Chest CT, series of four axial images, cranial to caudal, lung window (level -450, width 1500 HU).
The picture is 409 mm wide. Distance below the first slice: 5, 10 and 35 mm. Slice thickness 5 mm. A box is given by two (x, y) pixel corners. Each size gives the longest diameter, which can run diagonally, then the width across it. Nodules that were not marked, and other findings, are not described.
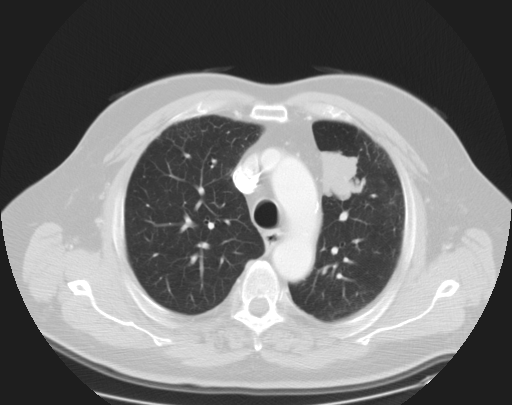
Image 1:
There is a solid mass in the left lung, anteriorly, measuring about 47 x 39 mm. It is of uniform soft-tissue density and hides the vessels within it. Location on the image: (321, 152)-(365, 200).
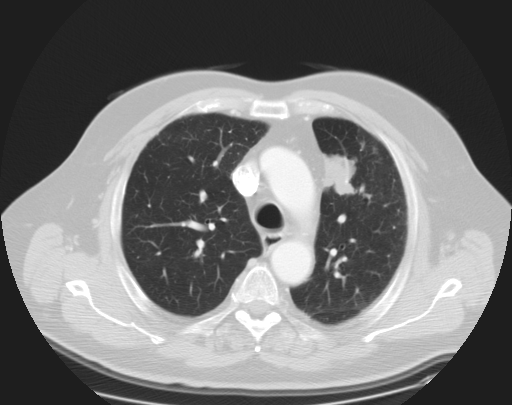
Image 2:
The mass measures about 41 x 32 mm here. Location on the image: (323, 154)-(357, 195).
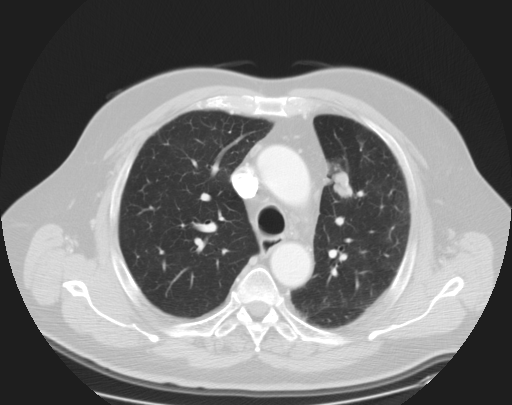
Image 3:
It measures about 25 x 21 mm on this slice. It lies within (325, 173)-(354, 198).
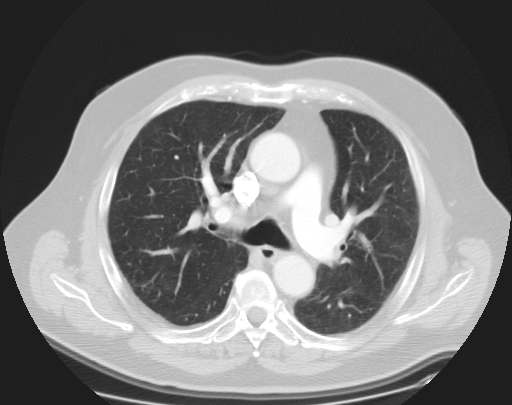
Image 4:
No nodule is marked on this slice.
IMPRESSION: Solid mass in the left lung, up to 47 mm on these images.